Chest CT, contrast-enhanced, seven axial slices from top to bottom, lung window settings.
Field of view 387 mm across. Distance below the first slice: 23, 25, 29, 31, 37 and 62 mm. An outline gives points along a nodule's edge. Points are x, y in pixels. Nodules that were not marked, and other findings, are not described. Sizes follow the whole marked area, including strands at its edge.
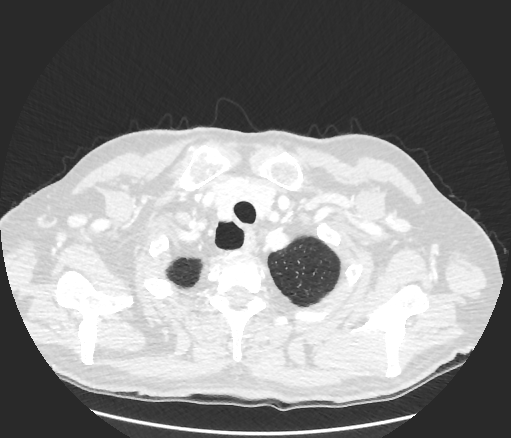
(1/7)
No nodule is marked on this slice.
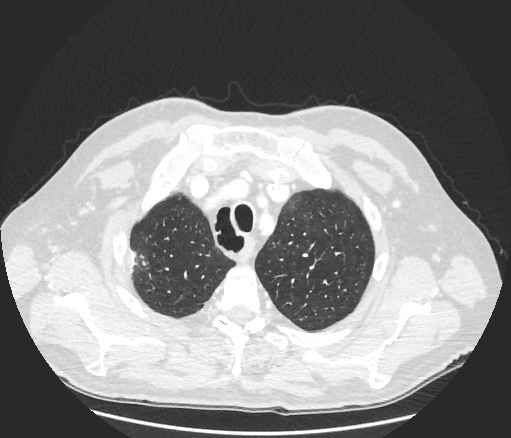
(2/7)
This slice shows an elongated, band-like lesion of about 21 by 7 mm in the right upper lobe. Its edge follows 129,248 131,261 130,275 133,271 132,267 135,264 138,264 134,260 134,257 137,254 136,252 134,252.
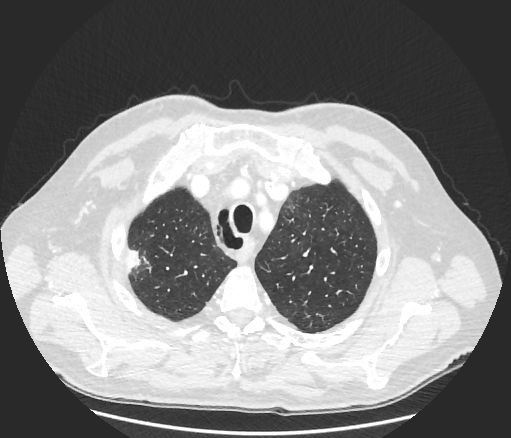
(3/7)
There is a solid nodule in the right upper lobe, measuring about 22 by 12 mm. Outline: 128,247 129,256 126,259 128,265 127,275 131,272 131,269 136,265 139,265 139,262 141,260 138,258 138,252 136,250 135,251 130,250.
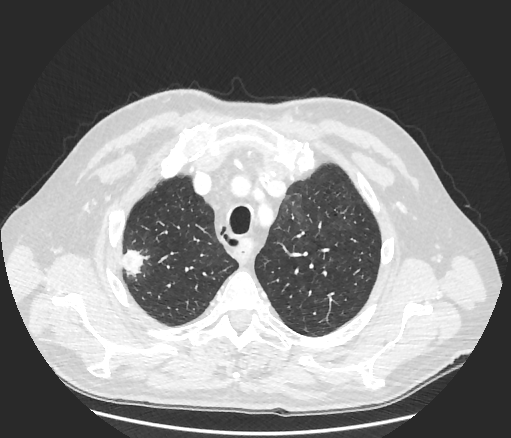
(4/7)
A solid nodule is seen in the right upper lobe; it measures about 24 by 20 mm on this slice. Outline: 128,249 122,259 122,265 128,271 126,276 131,274 136,276 138,272 141,272 139,271 143,264 142,260 147,260 150,256 143,256 139,251.
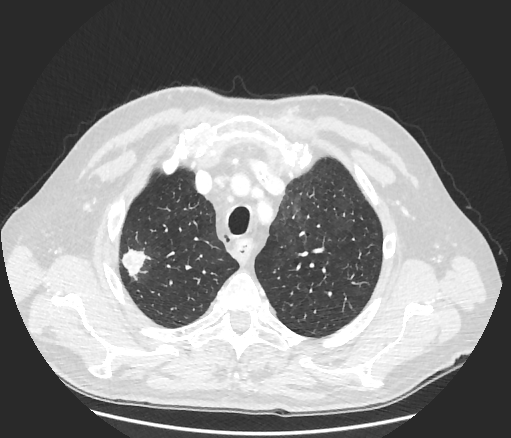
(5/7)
A lobulated or irregular solid nodule is seen in the right upper lobe; it measures about 26 by 22 mm on this slice. It is dense throughout, with no ground-glass part. Outline: 128,247 129,251 123,254 122,262 129,275 137,280 134,275 138,272 147,272 140,269 144,260 151,258 143,253 144,248 143,251 137,251.
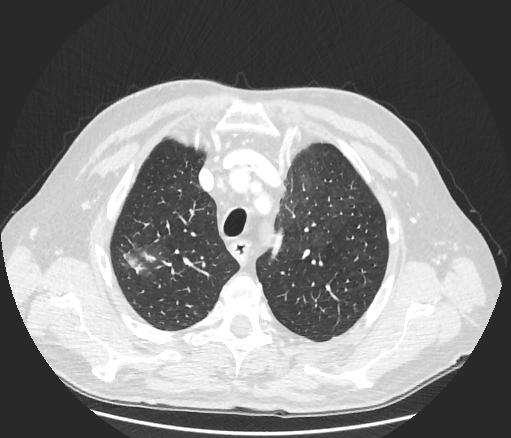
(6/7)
This slice shows two pulmonary nodules. (1) Solid nodule, 20 by 11 mm, in the right upper lobe, outline 124,254 124,258 129,262 131,267 136,270 138,275 140,270 145,269 141,266 142,264 135,263 137,259 131,254 129,255 129,252. (2) Solid nodule, 12 by 7 mm, in the right upper lobe, outline 141,256 145,257 150,262 152,259 156,259 150,254 149,256 147,255 145,252.
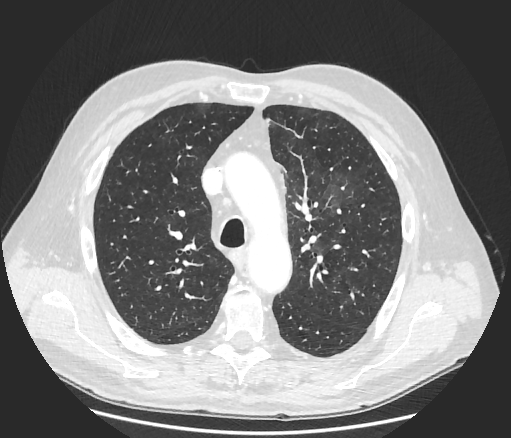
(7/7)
No nodule is recorded at this level.
Conclusion: Multiple pulmonary nodules in the right lung.